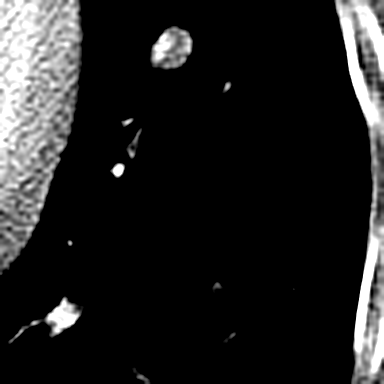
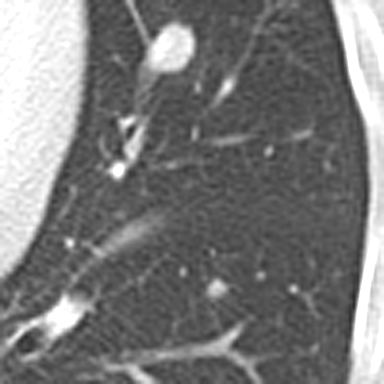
Thoracic CT, targeted axial slice, shown in a soft-tissue window and a lung window.
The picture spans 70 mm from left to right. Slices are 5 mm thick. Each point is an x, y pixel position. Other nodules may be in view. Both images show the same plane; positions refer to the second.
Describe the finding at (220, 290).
Nodule in the lung, surrounded by aerated lung, about 0.4 x 0.4 cm.